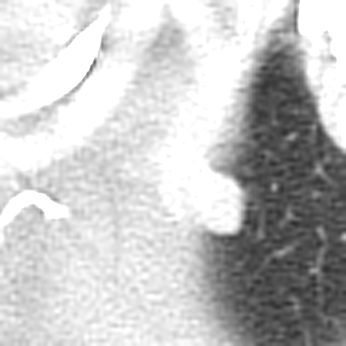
CT of the chest, enlarged axial slice, lung window.
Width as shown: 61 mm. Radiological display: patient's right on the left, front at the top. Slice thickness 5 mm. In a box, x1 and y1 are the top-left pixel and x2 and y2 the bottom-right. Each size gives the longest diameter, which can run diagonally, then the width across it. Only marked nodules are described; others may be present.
- Findings: This slice shows a solid nodule of about 1.3 x 0.8 cm in the lung, close to the pleura.
- Appearance: It is dense throughout, with no ground-glass part.
- Position: x1=202 y1=170 x2=246 y2=242.